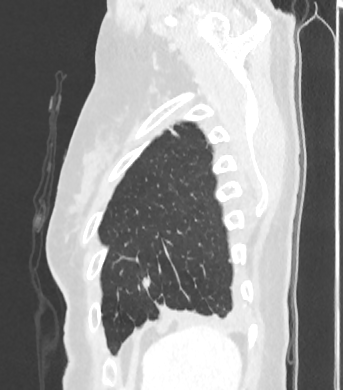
Chest CT, sagittal reconstruction, lung window (level -600, width 1500 HU).
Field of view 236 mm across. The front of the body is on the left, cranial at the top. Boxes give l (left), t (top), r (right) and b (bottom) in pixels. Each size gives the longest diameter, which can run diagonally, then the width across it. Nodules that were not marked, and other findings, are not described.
{"findings": "Two nodules are seen on this plane. (1) 0.7 x 0.6 cm solid nodule in the lower zone, within l=143, t=278, r=150, b=287. (2) Nodule, 0.8 x 0.4 cm, in the upper lobe, within l=171, t=129, r=179, b=137."}